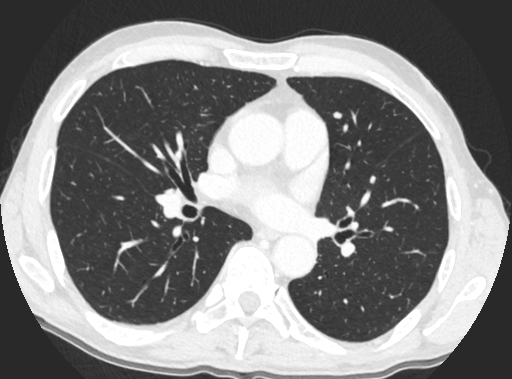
CT of the chest, axial image, lung window (level -550, width 1400 HU).
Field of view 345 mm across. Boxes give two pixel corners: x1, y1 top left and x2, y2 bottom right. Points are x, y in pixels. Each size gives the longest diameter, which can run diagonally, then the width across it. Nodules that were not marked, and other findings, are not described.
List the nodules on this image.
Two nodules are seen on this slice. (1) 6 mm nodule in the left mid lung, anteriorly, within x1=334 y1=113 x2=342 y2=120. (2) 6 x 4 mm nodule in the left mid lung, away from the chest wall, at (372, 180).